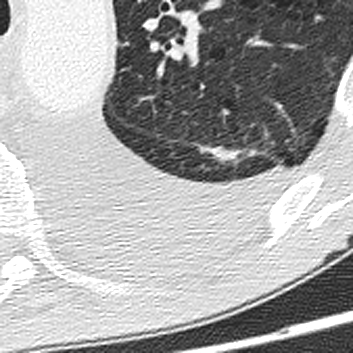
CT of the chest, magnified axial slice, lung window.
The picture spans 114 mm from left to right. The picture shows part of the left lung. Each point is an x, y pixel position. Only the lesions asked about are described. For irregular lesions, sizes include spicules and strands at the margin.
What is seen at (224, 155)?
Elongated, band-like lesion in the left lung, peripheral, about 20 by 5 mm.